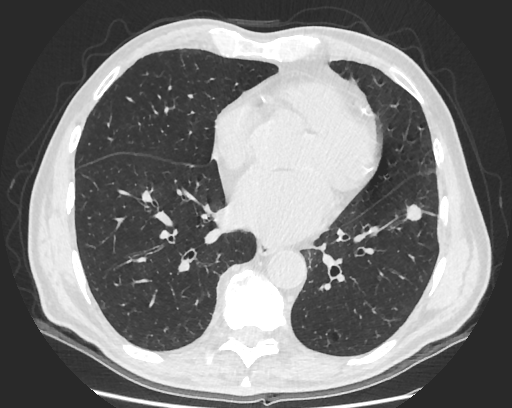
Thoracic CT, non-contrast, transverse slice, lung window.
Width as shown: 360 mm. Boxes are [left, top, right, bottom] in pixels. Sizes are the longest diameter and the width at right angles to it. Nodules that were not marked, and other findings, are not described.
A solid nodule is seen in the lower zone of the left lung; it measures about 1.4 x 1.2 cm on this slice. Position: [406, 203, 422, 221].